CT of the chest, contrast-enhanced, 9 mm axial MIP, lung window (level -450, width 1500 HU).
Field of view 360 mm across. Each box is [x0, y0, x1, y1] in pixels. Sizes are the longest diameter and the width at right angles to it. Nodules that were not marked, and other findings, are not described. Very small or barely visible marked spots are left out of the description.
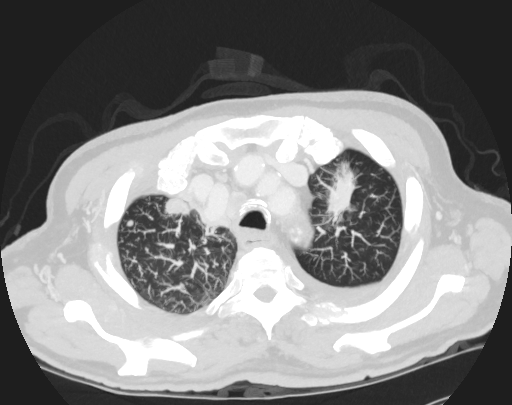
Findings: This projection shows at least two lesions. (1) 6 mm nodule in the upper zone of the right lung, within [127, 220, 134, 227]. (2) Solid mass, 40 x 17 mm, in the left upper lobe, within [328, 162, 355, 217].
IMPRESSION: Multiple pulmonary lesions in both lungs, up to 40 mm here.